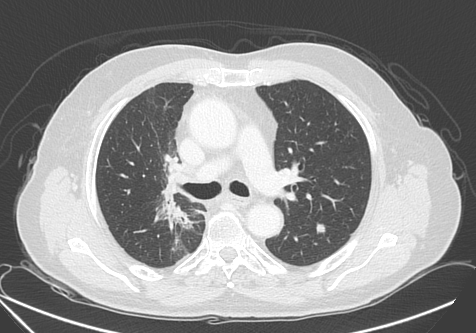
CT of the lungs, contrast-enhanced, an overview slice, then enlarged views.
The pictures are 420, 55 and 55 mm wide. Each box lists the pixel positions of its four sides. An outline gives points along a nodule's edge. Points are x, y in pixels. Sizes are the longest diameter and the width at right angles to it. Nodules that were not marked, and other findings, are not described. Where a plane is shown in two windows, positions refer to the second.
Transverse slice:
A solid nodule is seen in the left lung, posterior, away from the chest wall; it measures about 7 mm on this slice. It lies within left=317, top=226, right=324, bottom=232.
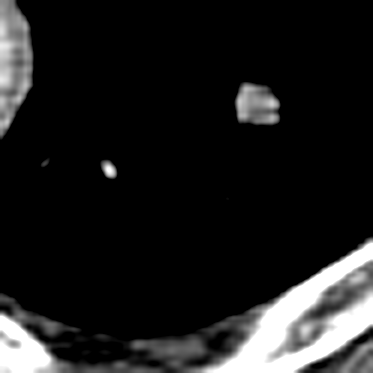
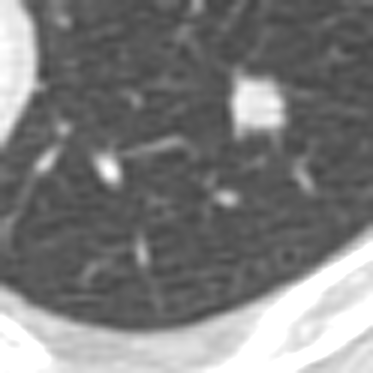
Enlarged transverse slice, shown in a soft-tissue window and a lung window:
A solid nodule is seen in the lung, surrounded by aerated lung; it measures about 7 mm on this slice. Its edge follows (243, 91) (235, 116) (256, 131) (273, 131) (282, 120) (280, 103) (264, 90).
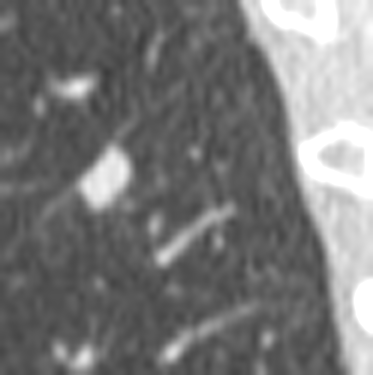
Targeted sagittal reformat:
This plane shows a solid nodule of about 9 x 5 mm in the lung. Outline: (123, 151) (103, 154) (86, 188) (92, 202) (109, 203) (129, 181) (131, 163).
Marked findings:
Solid nodule in the left lung. It is 7 mm at its widest and spans 8 mm craniocaudally.